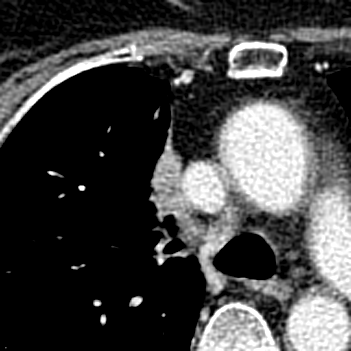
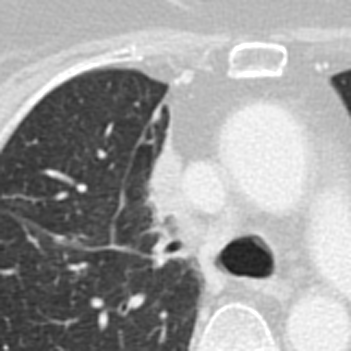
CT of the chest, multiplanar views of a mass.
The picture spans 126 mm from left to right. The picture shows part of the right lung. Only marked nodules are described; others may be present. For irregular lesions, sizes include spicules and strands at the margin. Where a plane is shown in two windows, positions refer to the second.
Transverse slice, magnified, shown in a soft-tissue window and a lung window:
There is a solid mass in the right lung, measuring about 45 by 18 mm. It is dense throughout, with no ground-glass part. On the soft-tissue window it remains visible, about 110 HU.
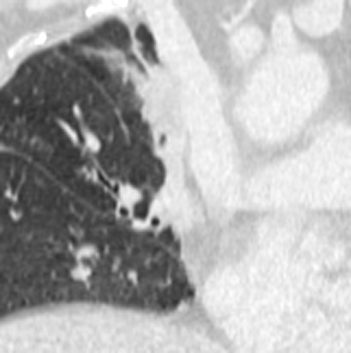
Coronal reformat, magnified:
It measures about 47 by 16 mm on this plane.
Conclusion: Solid mass in the right lung. It has a volume of about 18 mL and a craniocaudal extent of 81 mm.